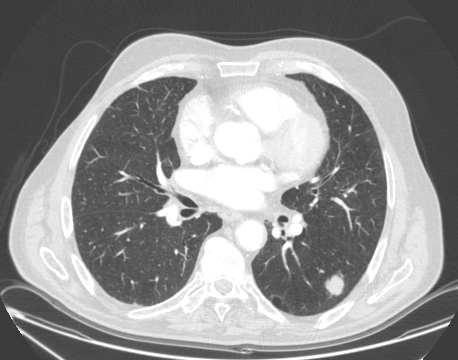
CT of the chest, contrast-enhanced, axial image, lung window settings.
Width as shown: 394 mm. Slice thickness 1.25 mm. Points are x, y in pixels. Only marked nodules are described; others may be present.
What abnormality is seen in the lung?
This slice shows a solid mass of about 1.7 x 1.5 cm in the left lung, posteriorly. It is larger on the slices above.
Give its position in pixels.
Location on the image: (335, 286).